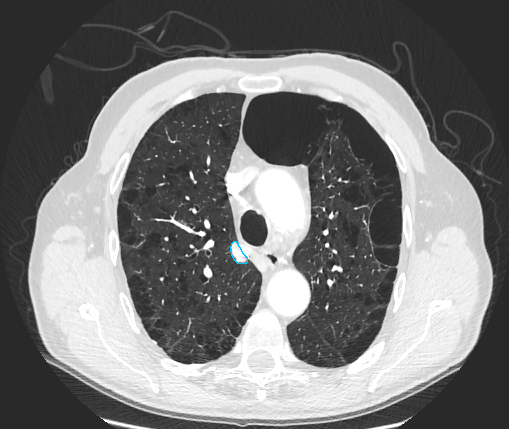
CT of the chest, contrast-enhanced, axial image at the level of the upper lung zones, lung window.
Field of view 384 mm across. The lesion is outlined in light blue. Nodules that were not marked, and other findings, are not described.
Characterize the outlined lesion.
There is a solid pulmonary nodule in the right upper lobe, against the mediastinum or hilum, measuring about 18 by 8 mm.
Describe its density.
It is dense throughout, with no ground-glass part.